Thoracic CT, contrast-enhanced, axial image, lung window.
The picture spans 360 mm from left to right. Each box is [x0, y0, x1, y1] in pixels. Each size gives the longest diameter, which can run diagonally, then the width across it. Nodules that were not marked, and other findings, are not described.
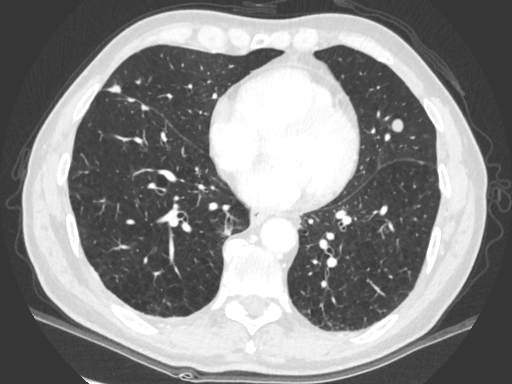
On this image: Two nodules are seen on this slice. (1) 5 mm nodule in the lower zone of the right lung, anterior, close to the pleura, within [113, 86, 119, 91]. (2) 8 x 6 mm solid nodule in the left lower lung, anteriorly, within [394, 121, 401, 131].
Summary: Multiple pulmonary nodules in both lungs, up to 8 mm here.